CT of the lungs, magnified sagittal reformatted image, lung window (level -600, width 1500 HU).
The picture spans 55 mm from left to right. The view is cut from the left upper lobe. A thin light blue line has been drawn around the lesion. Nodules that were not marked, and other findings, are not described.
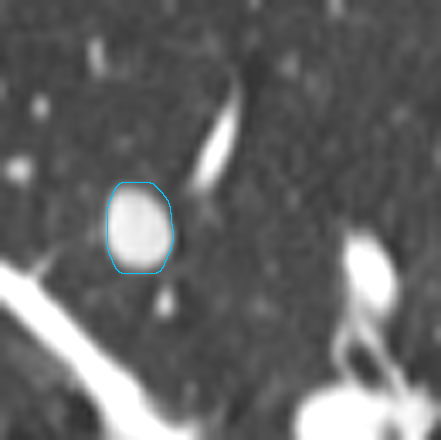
Description: Solid pulmonary nodule in the left upper lobe, about 1.2 x 0.9 cm.
IMPRESSION: Solid pulmonary nodule in the left upper lobe, 1.2 cm.